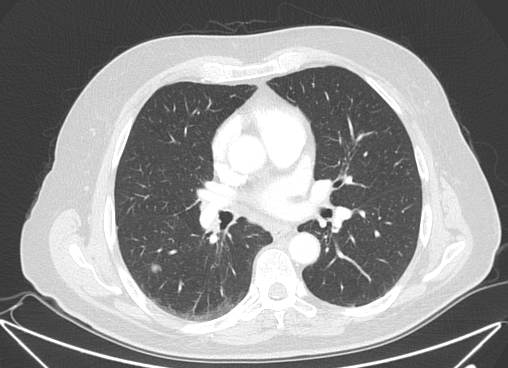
CT of the chest, contrast-enhanced, axial image at the level of the middle lung zones, lung window (level -600, width 1500 HU).
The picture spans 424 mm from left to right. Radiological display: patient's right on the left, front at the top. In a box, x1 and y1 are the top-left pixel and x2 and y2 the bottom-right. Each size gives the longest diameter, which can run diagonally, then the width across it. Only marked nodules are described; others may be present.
There is a solid nodule in the mid zone of the right lung, posterior, measuring about 0.7 x 0.6 cm. It is larger on the slices above. Its bounding box is x1=152 y1=266 x2=159 y2=273.